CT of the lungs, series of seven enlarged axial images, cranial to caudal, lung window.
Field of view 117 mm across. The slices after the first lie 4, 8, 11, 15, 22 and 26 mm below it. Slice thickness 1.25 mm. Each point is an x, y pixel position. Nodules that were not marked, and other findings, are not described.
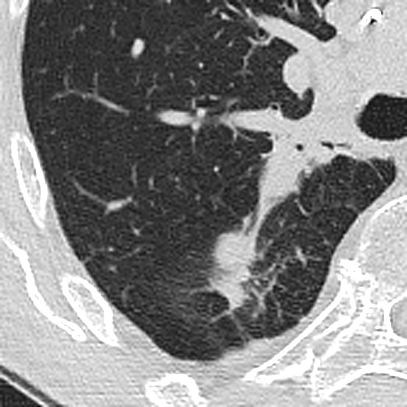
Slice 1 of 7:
Two nodules are seen on this slice. (1) Solid nodule, 23 by 13 mm, at (235, 253). (2) 27 by 14 mm solid nodule, at (281, 178).
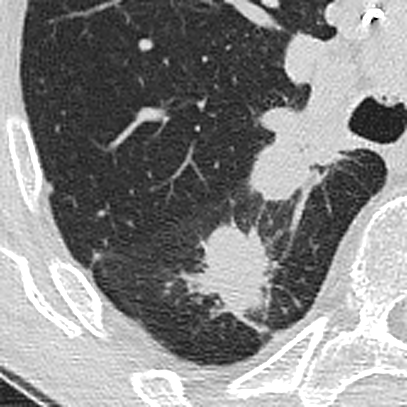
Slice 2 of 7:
This slice shows two pulmonary nodules. (1) 30 by 26 mm solid nodule, at (235, 268). (2) Solid nodule, 19 by 16 mm, at (283, 168).
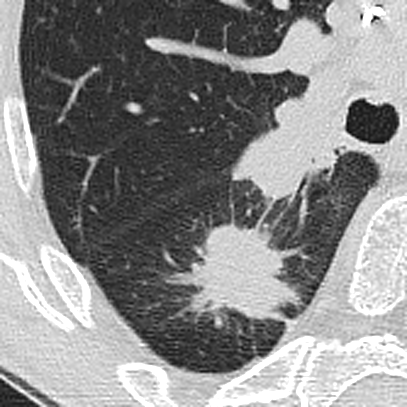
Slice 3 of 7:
Two lesions are seen on this slice. (1) Solid mass, 37 by 28 mm, at (239, 272). (2) 24 by 20 mm solid nodule, at (274, 162).
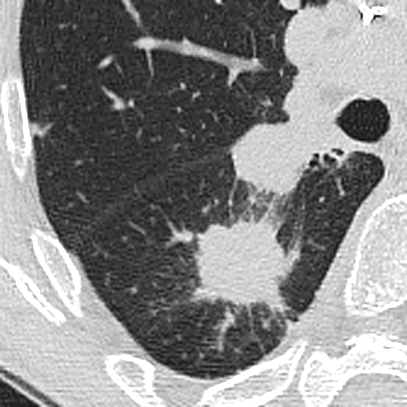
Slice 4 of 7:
Three lesions are seen on this slice. (1) 6 by 4 mm nodule, at (37, 130). (2) 34 by 32 mm solid mass, at (245, 266). (3) Solid nodule, 22 by 21 mm, at (270, 158).
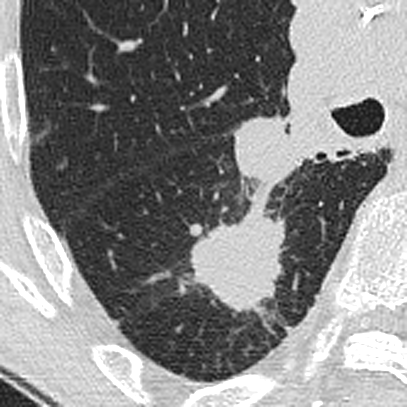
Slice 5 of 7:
There are two pulmonary lesions on this slice. (1) Solid mass, 31 by 27 mm, at (241, 264). (2) Solid nodule, 21 by 20 mm, at (264, 151).
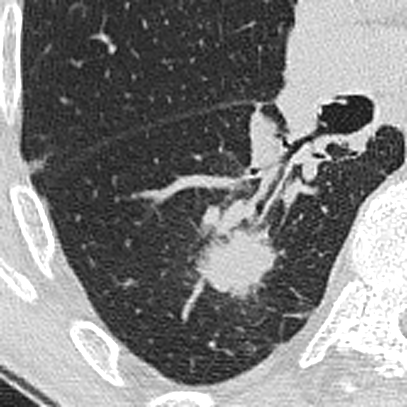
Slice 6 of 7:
There are two pulmonary nodules on this slice. (1) Solid nodule, 24 by 20 mm, at (236, 268). (2) 17 by 10 mm solid nodule, at (267, 148).
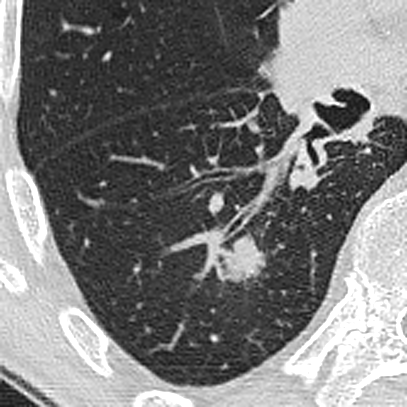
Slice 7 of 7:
There is a solid nodule in the lung, measuring about 15 by 13 mm.
Summary: Multiple pulmonary lesions.